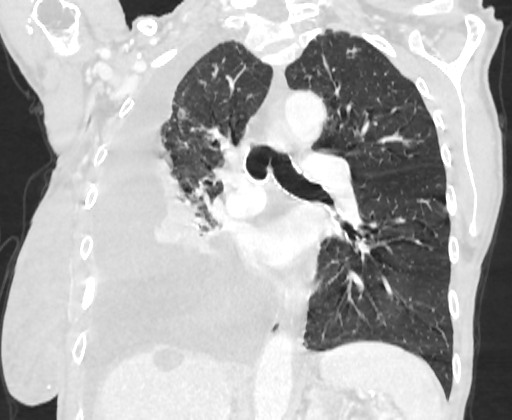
CT of the chest with intravenous contrast, coronal reformat, lung window settings.
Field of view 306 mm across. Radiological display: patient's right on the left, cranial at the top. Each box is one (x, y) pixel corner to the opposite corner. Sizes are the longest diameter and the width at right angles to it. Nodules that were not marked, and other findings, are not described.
Cluster of touching nodules or irregular nodule in the left upper lobe, about 8 x 6 mm. Location on the image: (348, 46) to (357, 57).